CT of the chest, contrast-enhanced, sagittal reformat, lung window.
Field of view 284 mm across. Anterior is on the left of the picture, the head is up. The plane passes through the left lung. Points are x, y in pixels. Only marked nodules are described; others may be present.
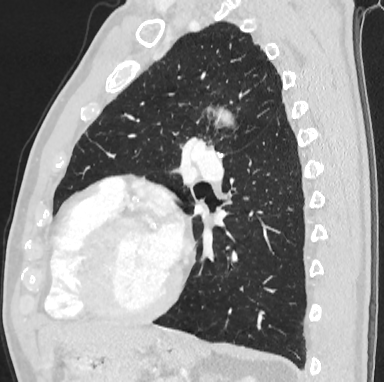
Description: Pulmonary nodule in the left mid zone, posterior, about 3 mm. Location on the image: (246, 197).